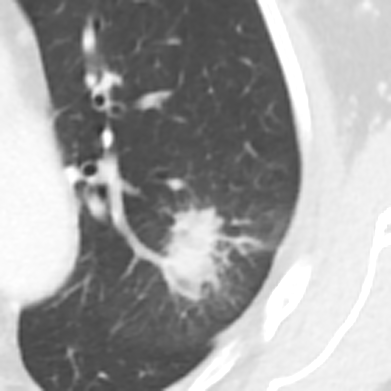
CT of the chest, series of five enlarged axial images, cranial to caudal, lung window settings.
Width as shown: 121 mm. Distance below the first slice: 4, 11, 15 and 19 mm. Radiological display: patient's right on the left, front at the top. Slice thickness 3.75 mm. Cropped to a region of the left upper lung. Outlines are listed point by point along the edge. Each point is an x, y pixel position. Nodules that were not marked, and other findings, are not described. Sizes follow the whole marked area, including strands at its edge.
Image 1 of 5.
This slice shows a solid mass of about 25 x 16 mm in the left upper lung. Its edge follows 211,213 196,219 192,212 177,223 176,230 189,233 177,238 172,255 160,261 171,282 174,274 199,281 210,265 207,254 216,236.
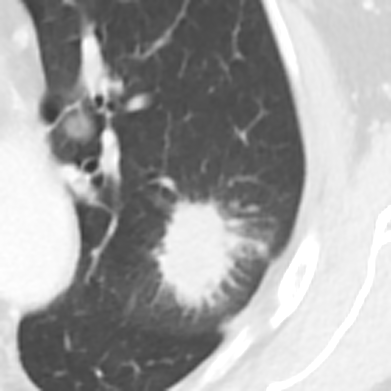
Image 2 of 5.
At this level it is about 30 x 26 mm. It is of uniform soft-tissue density and hides the vessels within it. Outline: 182,205 168,227 167,252 159,260 166,279 179,294 198,301 217,285 231,263 225,253 239,239 223,230 222,221 211,207.
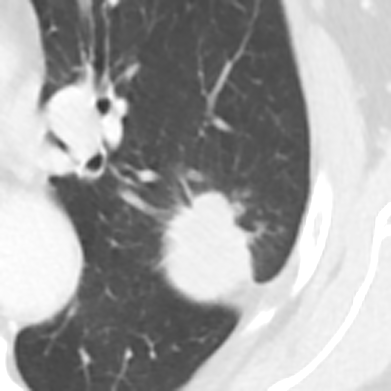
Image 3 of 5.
About 35 x 26 mm here. Outline: 197,198 171,221 168,267 173,280 197,298 244,287 244,300 255,286 245,236 219,196.
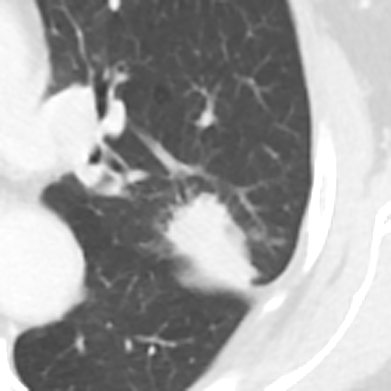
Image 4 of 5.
It measures about 32 x 19 mm on this slice. Outline: 180,210 179,218 170,226 169,237 195,258 205,275 245,288 252,271 239,252 239,239 225,232 225,210 212,198 200,198.
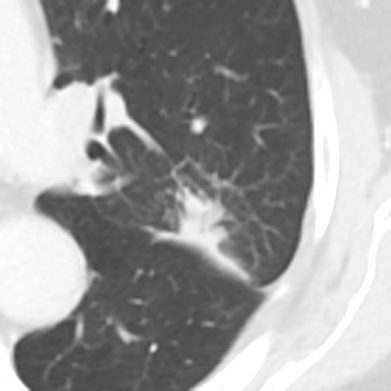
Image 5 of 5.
It measures about 18 x 13 mm on this slice. Its edge follows 188,194 187,207 194,216 182,224 179,238 211,248 220,237 218,232 211,232 208,227 211,222 211,205 203,204.
Conclusion: Solid mass in the upper zone of the left lung, up to 35 mm on these images.